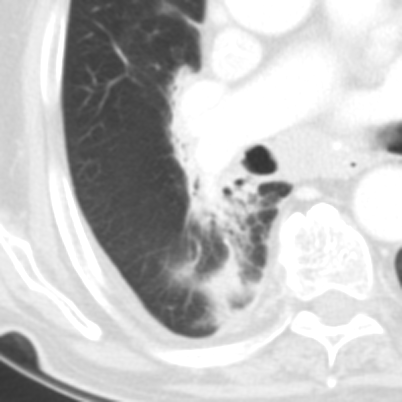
Thoracic CT, series of four enlarged axial images, cranial to caudal, lung window.
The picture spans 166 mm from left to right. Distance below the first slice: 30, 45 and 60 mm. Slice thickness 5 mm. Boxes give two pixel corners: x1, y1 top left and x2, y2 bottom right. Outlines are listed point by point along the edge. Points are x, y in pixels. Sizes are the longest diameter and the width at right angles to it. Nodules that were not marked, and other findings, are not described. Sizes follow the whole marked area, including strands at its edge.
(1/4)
At least two lesions are seen on this slice. (1) Irregular mass or group of merging nodules, 39 x 37 mm, within x1=170 y1=239 x2=258 y2=328. (2) Irregular mass or group of merging nodules, 35 x 33 mm, within x1=187 y1=168 x2=261 y2=249.
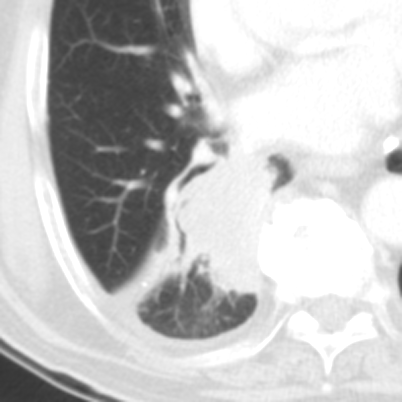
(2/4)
This slice shows a solid mass of about 62 x 47 mm in the lung. It lies within x1=179 y1=148 x2=279 y2=297.
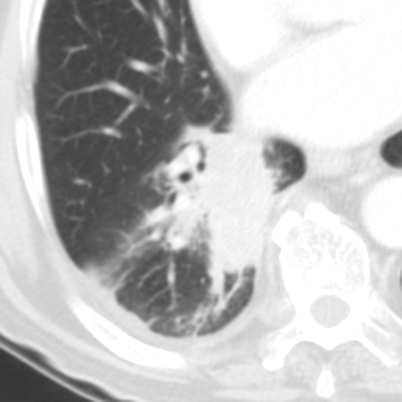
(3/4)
This slice shows a group of merging nodules or irregular mass of about 75 x 54 mm in the lung. It lies within x1=142 y1=122 x2=281 y2=300.
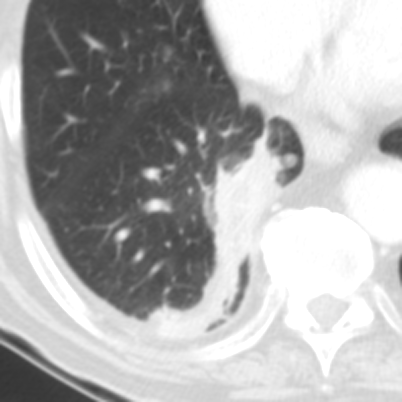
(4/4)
There is an irregular mass or group of merging nodules in the lung, measuring about 94 x 35 mm. Its outline runs through 267,129 241,167 217,168 211,199 217,268 194,305 161,307 150,322 196,330 235,299 265,210 281,189 277,174 297,163 294,154 271,150.
IMPRESSION: Multiple pulmonary lesions.